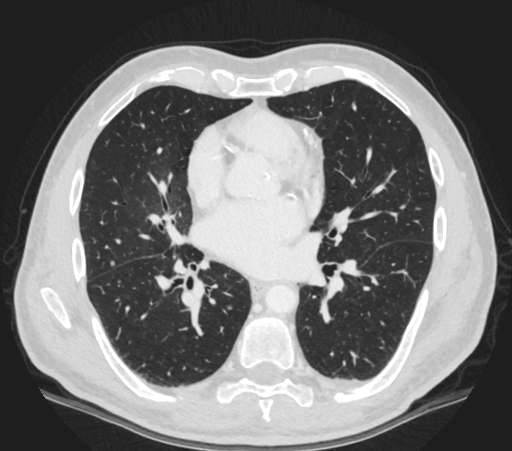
CT of the chest with intravenous contrast, axial slice, lung window.
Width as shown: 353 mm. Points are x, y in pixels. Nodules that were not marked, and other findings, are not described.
Description: There is a nodule in the right lung, away from the chest wall, measuring about 5 mm. Position: (113, 263).
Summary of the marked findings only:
Nodule in the right lung, 4 mm in average diameter.